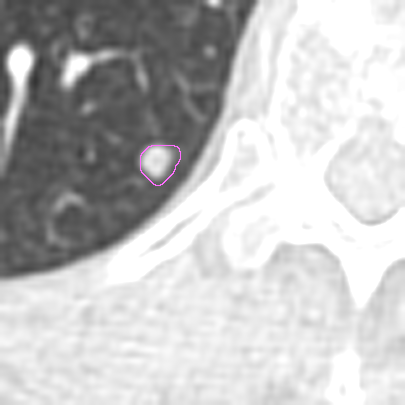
Thoracic CT, axial slice, magnified, lung window.
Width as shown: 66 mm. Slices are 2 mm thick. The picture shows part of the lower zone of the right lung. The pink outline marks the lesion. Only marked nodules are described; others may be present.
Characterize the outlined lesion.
There is a nodule in the lower zone of the right lung, measuring about 7 mm.